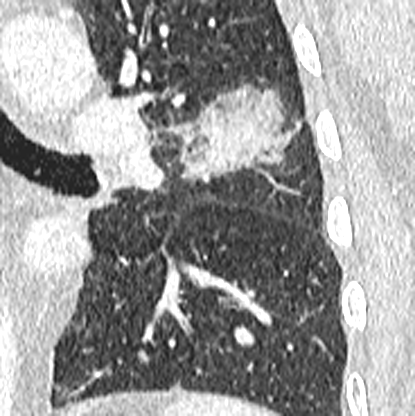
Chest CT, magnified coronal reformatted image, lung window (level -500, width 1500 HU).
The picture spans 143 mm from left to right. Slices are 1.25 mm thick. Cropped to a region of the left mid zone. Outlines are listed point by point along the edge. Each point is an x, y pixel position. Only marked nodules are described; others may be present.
FINDINGS: A solid mass is seen in the left mid zone; it measures about 43 by 33 mm on this plane. It is dense throughout, with no ground-glass part. Its edge follows 273,87 242,81 210,99 178,146 188,179 210,182 249,165 282,163 298,126 283,125 290,118.